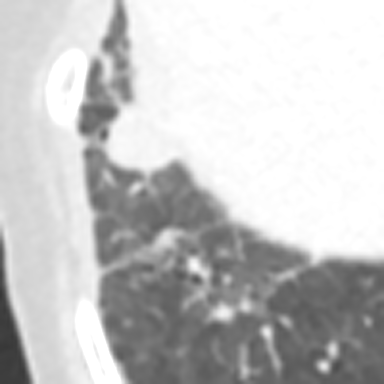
Thoracic CT, targeted transverse slice, lung window (level -600, width 1500 HU).
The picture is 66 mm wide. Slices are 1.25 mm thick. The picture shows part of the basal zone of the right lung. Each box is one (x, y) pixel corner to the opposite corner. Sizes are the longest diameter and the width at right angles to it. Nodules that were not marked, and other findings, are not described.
Findings: A solid nodule is seen in the right basal lung; it measures about 14 by 11 mm on this slice. It is of uniform soft-tissue density and hides the vessels within it. Its bounding box is (111, 100) to (183, 176).
Conclusion: Basal zone of the right lung: solid nodule, 14 mm.